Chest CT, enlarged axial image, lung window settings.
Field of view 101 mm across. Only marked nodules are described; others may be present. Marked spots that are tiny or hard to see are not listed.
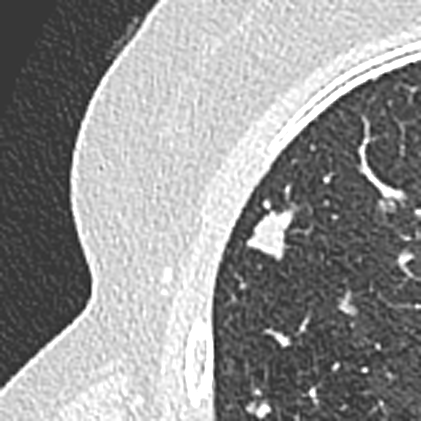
A solid nodule is seen in the lung, close to the pleura; it measures about 13 x 12 mm on this slice.